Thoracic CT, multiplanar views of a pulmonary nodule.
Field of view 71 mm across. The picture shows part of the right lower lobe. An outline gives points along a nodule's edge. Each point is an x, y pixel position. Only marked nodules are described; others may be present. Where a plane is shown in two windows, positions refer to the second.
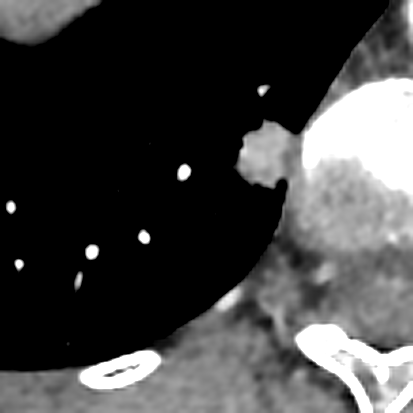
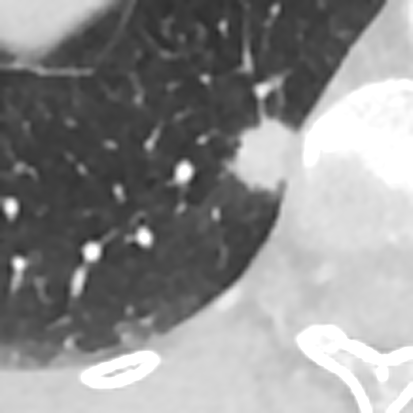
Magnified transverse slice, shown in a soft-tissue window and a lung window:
There is a solid pulmonary nodule in the right lower lobe, measuring about 13 x 10 mm. It is dense throughout, with no ground-glass part. It is of soft-tissue attenuation, about 70 HU. Outline: 275,117 263,118 243,133 231,162 232,173 259,192 279,187 297,133.
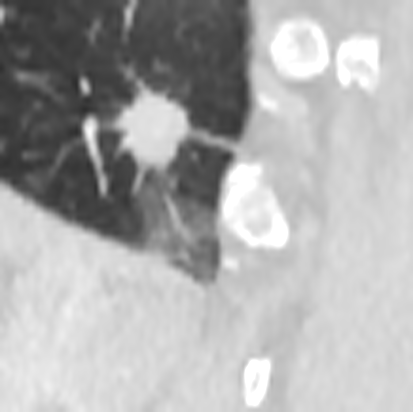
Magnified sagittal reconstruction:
The pulmonary nodule measures about 14 x 13 mm here. Outline: 130,95 120,123 126,149 139,165 167,165 178,158 190,131 184,103 167,94.
Impression: Solid pulmonary nodule in the right lower lobe. It is 13 x 10 mm at its widest and spans 12 mm craniocaudally.